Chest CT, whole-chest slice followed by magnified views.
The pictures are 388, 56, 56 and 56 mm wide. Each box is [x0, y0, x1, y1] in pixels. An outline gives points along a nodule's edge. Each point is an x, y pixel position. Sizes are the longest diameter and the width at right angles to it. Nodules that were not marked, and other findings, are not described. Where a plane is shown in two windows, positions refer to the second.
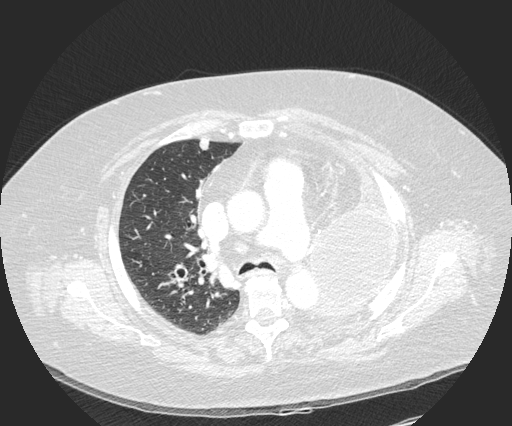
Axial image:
Round solid nodule in the lung, anteriorly, abutting the pleura, about 9 mm. Its bounding box is [199, 140, 209, 149].
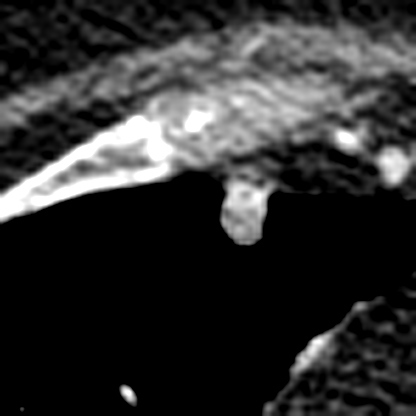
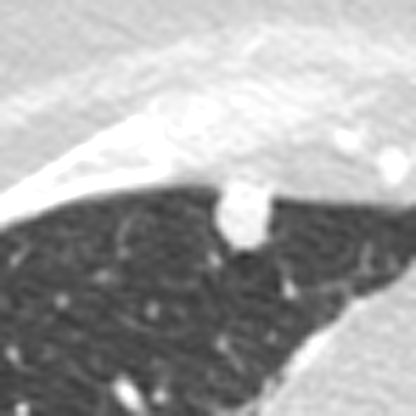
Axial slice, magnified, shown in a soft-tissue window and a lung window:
A round solid nodule is seen in the lung, abutting the pleura; it measures about 9 mm on this slice. Outline: 225,193 214,227 233,246 262,245 274,199 264,191.
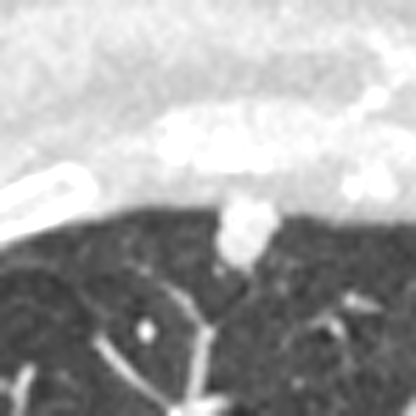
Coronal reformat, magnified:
This plane shows a solid nodule of about 10 x 8 mm in the lung. Its outline runs through 227,209 215,222 220,255 228,266 254,266 267,256 283,218 264,208.
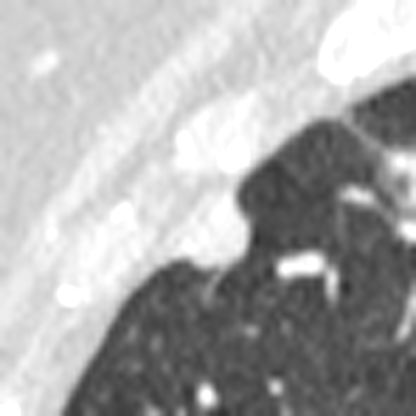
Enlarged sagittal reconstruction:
This plane shows an oval solid nodule of about 10 x 7 mm in the lung. Its edge follows 244,209 222,209 208,230 197,233 192,254 200,266 232,266 244,257 253,230.
IMPRESSION: Solid nodule in the lung. It has a volume of about 320 mm³ and a craniocaudal extent of 8 mm.